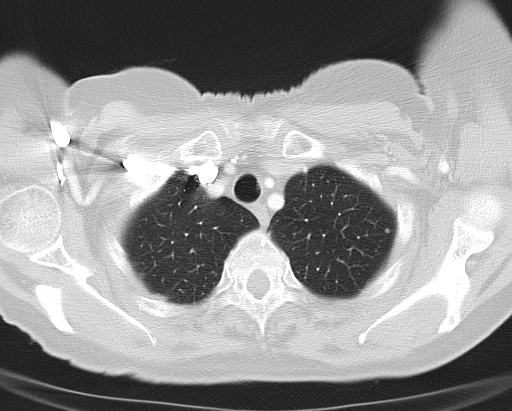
CT of the chest with intravenous contrast, axial slice, lung window (level -450, width 1500 HU).
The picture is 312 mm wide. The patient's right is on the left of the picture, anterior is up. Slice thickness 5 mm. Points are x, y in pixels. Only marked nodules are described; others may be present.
This slice shows two pulmonary nodules. (1) Nodule, 3 mm, in the left apical lung, anterior, at (333, 195). (2) 4 mm nodule in the left apical zone, subpleural, at (388, 230).